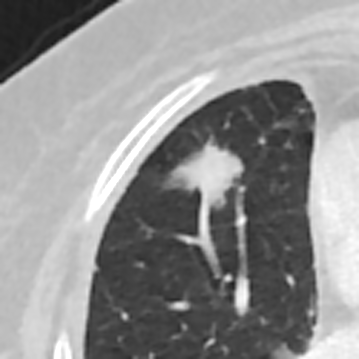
Chest CT, axial image, magnified, lung window (level -450, width 1500 HU).
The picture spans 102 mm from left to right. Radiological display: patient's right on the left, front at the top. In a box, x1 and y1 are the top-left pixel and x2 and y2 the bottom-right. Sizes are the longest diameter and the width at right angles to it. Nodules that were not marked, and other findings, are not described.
An irregularly shaped solid nodule is seen in the lung, close to the pleura; it measures about 2.0 x 1.5 cm on this slice. It lies within x1=175 y1=147 x2=243 y2=200.